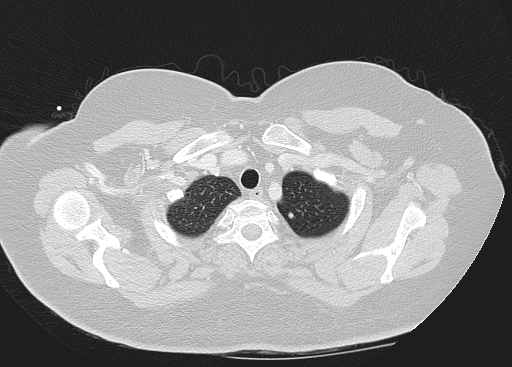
Chest CT with intravenous contrast, series of six axial images, cranial to caudal, lung window settings.
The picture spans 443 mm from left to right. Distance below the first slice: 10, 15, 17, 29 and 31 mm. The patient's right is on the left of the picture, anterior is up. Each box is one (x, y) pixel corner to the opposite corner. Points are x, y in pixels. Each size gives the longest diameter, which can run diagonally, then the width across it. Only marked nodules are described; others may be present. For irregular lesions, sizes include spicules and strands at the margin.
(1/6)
There is a nodule in the left apical lung, measuring about 7 by 5 mm. It lies at (291, 215).
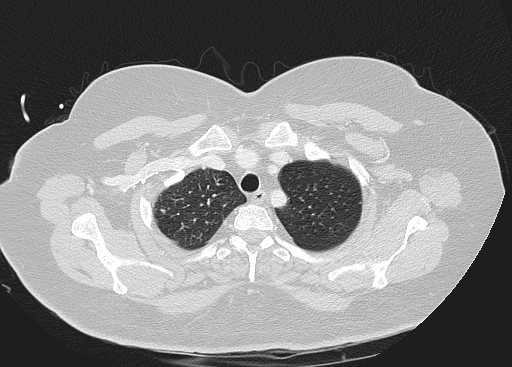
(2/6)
This slice shows two pulmonary nodules. (1) Nodule, 5 mm, in the apical zone of the right lung, at (164, 211). (2) Nodule, 4 mm, in the apical zone of the left lung, abutting the pleura, at (360, 203).
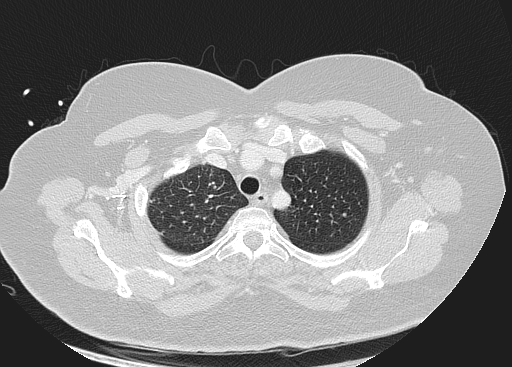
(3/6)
Three nodules are seen on this slice. (1) Nodule, 4 mm, in the right apical zone, at (153, 200). (2) 4 mm nodule in the right apical zone, anteriorly, surrounded by aerated lung, at (215, 187). (3) Nodule, 4 mm, in the left apical lung, surrounded by aerated lung, at (344, 215).
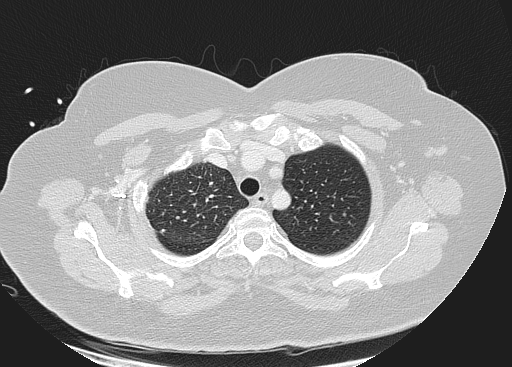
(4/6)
There are three pulmonary nodules on this slice. (1) 8 by 5 mm nodule in the apical zone of the right lung, posterior, close to the pleura, within (159, 228) to (166, 234). (2) 4 mm nodule in the apical zone of the right lung, away from the chest wall, at (178, 218). (3) 5 mm nodule in the left apical zone, away from the chest wall, at (345, 215).
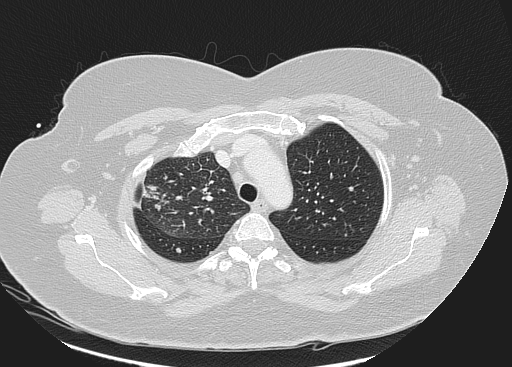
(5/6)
This slice shows at least three lesions. (1) Group of merging nodules or irregular mass, 30 by 20 mm, in the right lung, within (135, 177) to (158, 211). (2) 6 mm nodule in the right upper zone, posterior, subpleural, at (178, 250). (3) Nodule, 5 mm, in the upper zone of the left lung, away from the chest wall, at (352, 189).
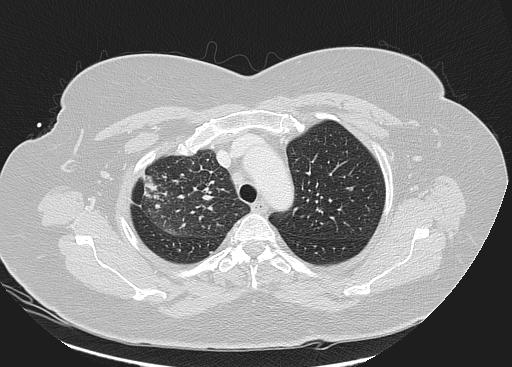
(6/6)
At least two nodules are seen on this slice. (1) Irregular nodule or cluster of touching nodules, 24 by 14 mm, in the right lung, within (143, 175) to (158, 199). (2) Nodule, 5 mm, in the left upper lung, away from the chest wall, at (350, 189).
Conclusion: Multiple pulmonary lesions in both lungs.